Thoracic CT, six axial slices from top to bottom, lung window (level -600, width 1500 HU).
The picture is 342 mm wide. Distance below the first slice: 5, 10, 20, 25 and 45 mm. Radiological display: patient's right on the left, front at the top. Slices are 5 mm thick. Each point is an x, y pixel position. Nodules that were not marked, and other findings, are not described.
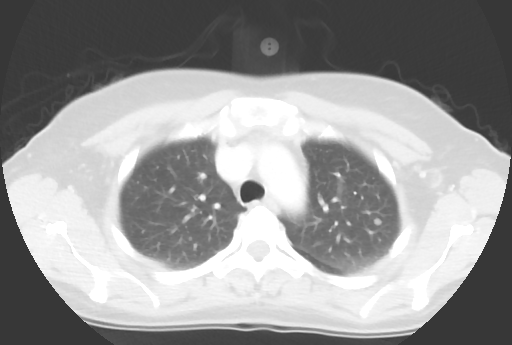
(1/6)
Two nodules are seen on this slice. (1) Nodule, 6 mm, in the right upper lung, anteriorly, at (203, 175). (2) Nodule, 6 mm, in the left upper zone, at (377, 222).
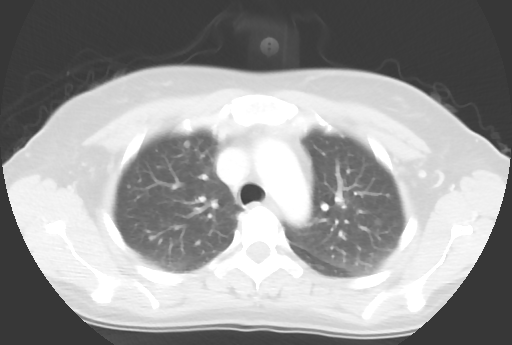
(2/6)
This slice shows four pulmonary nodules. (1) Nodule, 4 mm, in the right upper lung, peripheral, at (130, 186). (2) Nodule, 4 mm, in the right upper zone, posteriorly, at (151, 237). (3) 7 mm nodule in the right upper lung, anteriorly, close to the pleura, at (188, 143). (4) Nodule, 3 mm, in the upper zone of the left lung, at (388, 195).
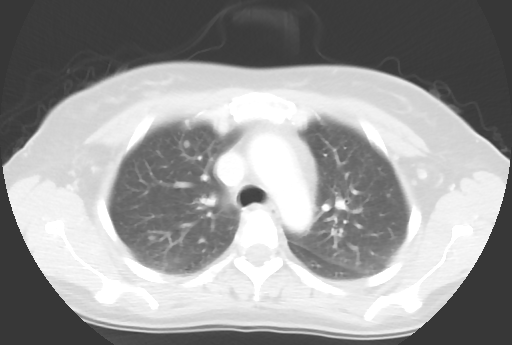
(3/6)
This slice shows at least three nodules. (1) 6 x 4 mm nodule in the upper zone of the right lung, posterior, at (153, 237). (2) Nodule, 6 mm, in the right upper zone, anterior, subpleural, at (186, 145). (3) Cluster of touching nodules or irregular nodule, 7 x 5 mm, in the left upper lung, close to the pleura, at (389, 195).
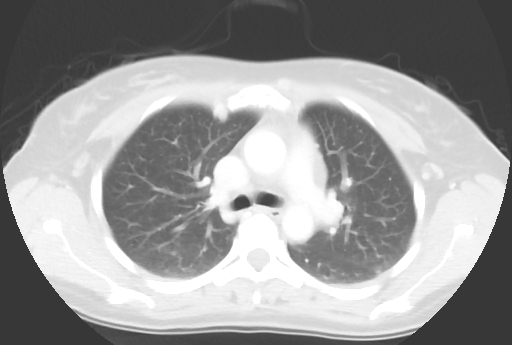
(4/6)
Three nodules are seen on this slice. (1) 3 mm nodule in the left lung, posteriorly, at (307, 261). (2) Nodule, 4 mm, in the left lung, anteriorly, at (318, 146). (3) 6 mm nodule in the left lung, posteriorly, abutting the pleura, at (378, 271).
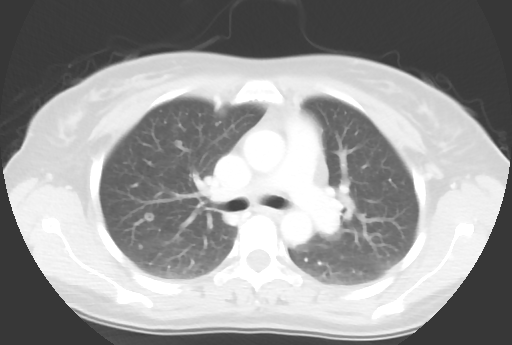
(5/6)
Four nodules are seen on this slice. (1) 5 mm nodule in the right lung, posteriorly, subpleural, at (141, 247). (2) 7 mm nodule in the right mid lung, surrounded by aerated lung, at (149, 218). (3) Nodule, 6 mm, in the right lung, anteriorly, surrounded by aerated lung, at (178, 143). (4) 4 mm nodule in the left lung, posteriorly, subpleural, at (306, 260).
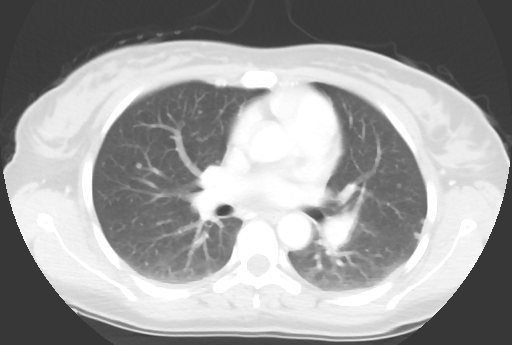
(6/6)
Six nodules are seen on this slice. (1) Nodule, 6 mm, in the right mid lung, surrounded by aerated lung, at (139, 166). (2) Nodule, 4 mm, in the mid zone of the right lung, anteriorly, surrounded by aerated lung, at (200, 112). (3) Nodule, 4 mm, in the right mid lung, against the mediastinum or hilum, at (217, 161). (4) Nodule, 5 mm, in the left mid lung, at (399, 186). (5) 5 mm nodule in the left mid lung, posterior, against the costal pleura, at (417, 235). (6) Nodule, 6 x 3 mm, in the left mid zone, abutting the pleura, at (423, 221).
Impression: Multiple pulmonary nodules in both lungs.